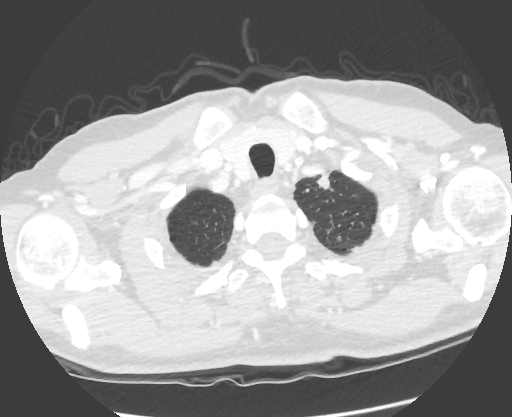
Chest CT, contrast-enhanced, six axial slices from top to bottom, lung window settings.
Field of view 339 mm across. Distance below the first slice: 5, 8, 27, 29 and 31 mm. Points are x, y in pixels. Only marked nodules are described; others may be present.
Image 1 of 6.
This slice shows two pulmonary nodules. (1) 0.3 x 0.3 cm pulmonary nodule in the left upper zone, at (307, 189). (2) Solid pulmonary nodule, 1.2 x 1.0 cm, in the left upper lobe, peripheral, at (324, 181).
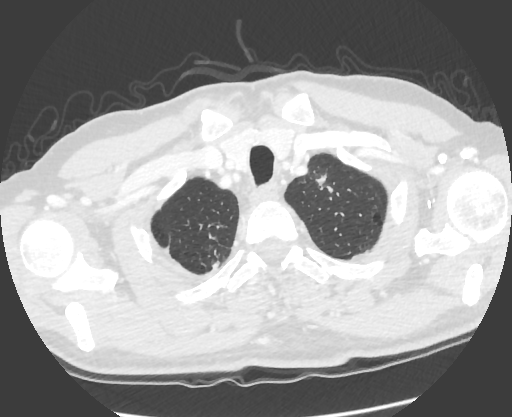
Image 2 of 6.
There are two pulmonary nodules on this slice. (1) 0.6 x 0.4 cm pulmonary nodule in the upper zone of the right lung, posteriorly, at (216, 266). (2) 0.7 x 0.5 cm solid pulmonary nodule in the left upper lobe, at (320, 180).
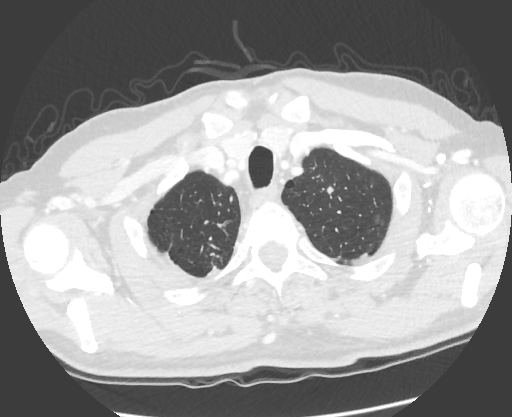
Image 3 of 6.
A solid pulmonary nodule is seen in the left upper lobe; it measures about 0.4 x 0.4 cm on this slice. This slice passes near its lower edge. It lies at (330, 190).
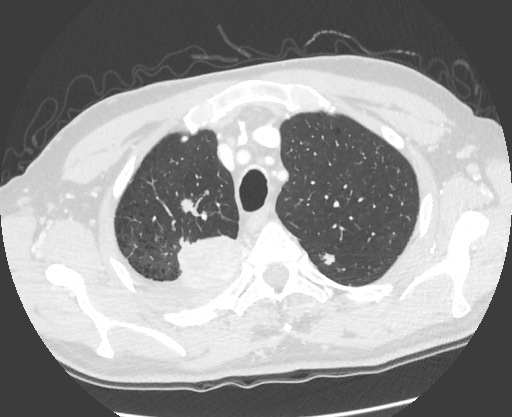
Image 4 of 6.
This slice shows three pulmonary lesions. (1) Pulmonary nodule, 1.0 x 0.7 cm, in the right upper lung, away from the chest wall, at (187, 204). (2) 4.6 x 3.4 cm solid mass in the right upper zone, posterior, at (204, 264). (3) Pulmonary nodule, 0.9 x 0.8 cm, in the left upper zone, posterior, close to the pleura, at (329, 259).
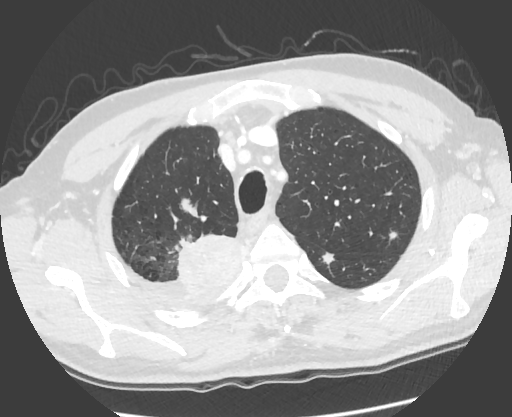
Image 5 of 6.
There are four pulmonary lesions on this slice. (1) Pulmonary nodule, 0.8 x 0.7 cm, in the right upper lung, surrounded by aerated lung, at (185, 206). (2) 4.8 x 3.7 cm solid mass in the right upper lung, posterior, at (207, 263). (3) Pulmonary nodule, 0.6 x 0.6 cm, in the left upper lung, posterior, at (327, 258). (4) Pulmonary nodule, 0.5 x 0.5 cm, in the upper zone of the left lung, close to the pleura, at (393, 236).
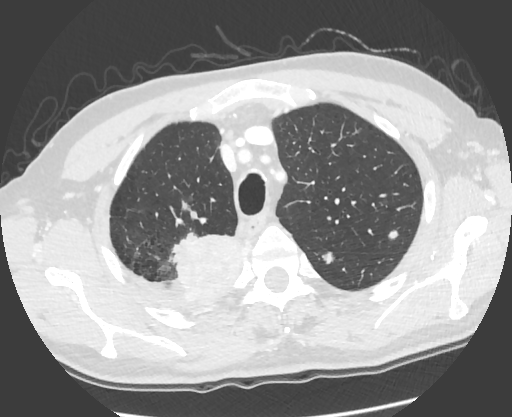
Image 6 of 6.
Three lesions are seen on this slice. (1) 4.9 x 4.3 cm solid mass in the right upper lung, posteriorly, at (204, 266). (2) 0.9 x 0.8 cm pulmonary nodule in the upper zone of the left lung, posteriorly, peripheral, at (330, 258). (3) Pulmonary nodule, 0.6 x 0.5 cm, in the left upper lung, close to the pleura, at (393, 234).
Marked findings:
Multiple pulmonary lesions in both lungs.